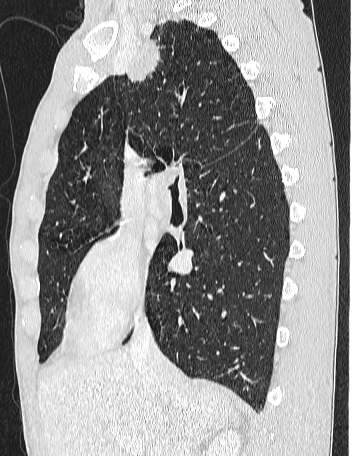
CT of the chest with intravenous contrast, sagittal reconstruction, lung window settings.
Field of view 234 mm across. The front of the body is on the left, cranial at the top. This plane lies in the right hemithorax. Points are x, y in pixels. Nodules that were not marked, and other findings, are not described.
{"findings": "There is a solid nodule in the right apical zone, anterior, measuring about 3.0 x 1.8 cm.", "appearance": "It is of uniform soft-tissue density and hides the vessels within it.", "position": "(144, 64).", "impression": "Apical zone of the right lung: solid nodule, 3.0 cm."}